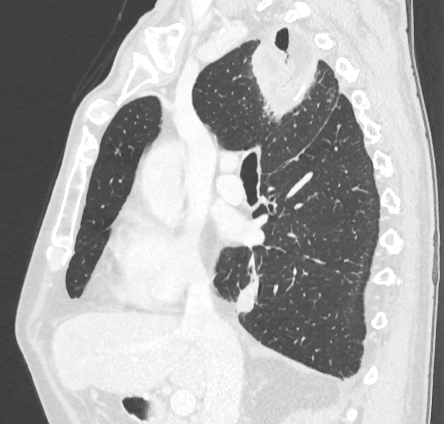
Chest CT, contrast-enhanced, sagittal reformatted image, lung window settings.
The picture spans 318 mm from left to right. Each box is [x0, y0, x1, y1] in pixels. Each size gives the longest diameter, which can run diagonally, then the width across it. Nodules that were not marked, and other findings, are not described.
FINDINGS: This plane shows a solid nodule of about 3.0 x 1.5 cm in the lower lobe. It is of uniform soft-tissue density and hides the vessels within it. Its bounding box is [235, 276, 259, 311].